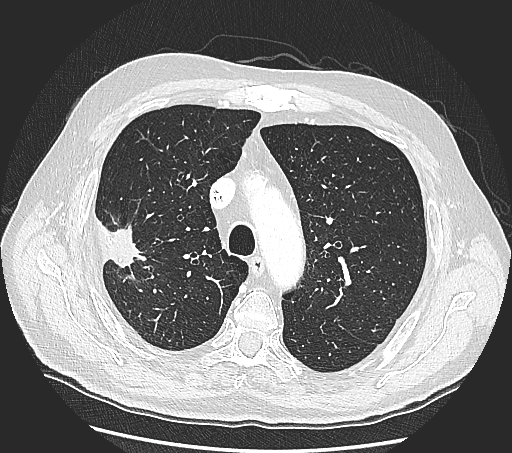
CT of the chest, axial slice, lung window.
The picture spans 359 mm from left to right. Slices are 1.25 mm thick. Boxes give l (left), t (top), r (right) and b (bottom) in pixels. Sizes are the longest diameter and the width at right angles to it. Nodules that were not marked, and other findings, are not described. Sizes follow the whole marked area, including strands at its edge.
- Findings: This slice shows a solid mass of about 4.0 x 3.2 cm in the right upper lobe, against the costal pleura.
- Position: It lies within l=98, t=222, r=141, b=268.